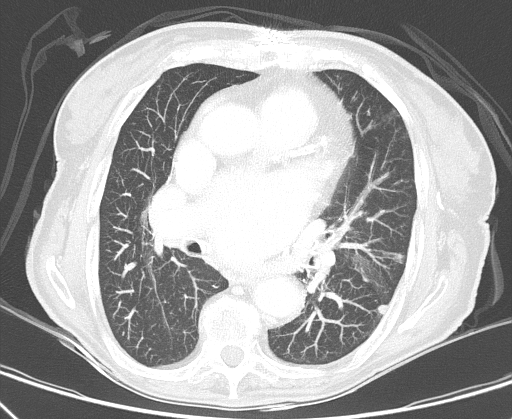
CT of the chest, axial maximum intensity projection, 9 mm slab, lung window settings.
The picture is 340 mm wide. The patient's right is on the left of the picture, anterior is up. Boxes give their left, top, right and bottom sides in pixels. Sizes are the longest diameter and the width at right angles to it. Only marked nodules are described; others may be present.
- Findings: This projection shows a solid pulmonary nodule of about 8 mm in the mid zone of the left lung, posteriorly.
- Position: left=377, top=305, right=388, bottom=315.
- Impression: Mid zone of the left lung: solid pulmonary nodule, 8 mm.